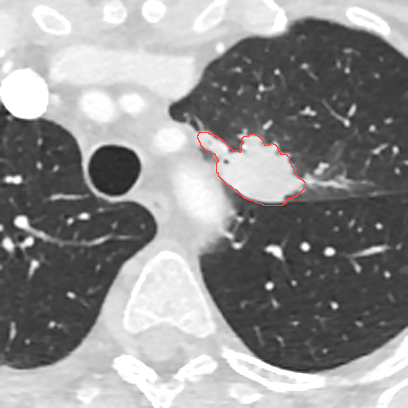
CT of the chest, enlarged transverse slice, lung window (level -500, width 1500 HU).
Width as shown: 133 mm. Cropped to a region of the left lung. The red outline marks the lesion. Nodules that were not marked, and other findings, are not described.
This slice shows an irregular solid lung mass of about 3.8 x 1.9 cm in the left lung. It is dense throughout, with no ground-glass part.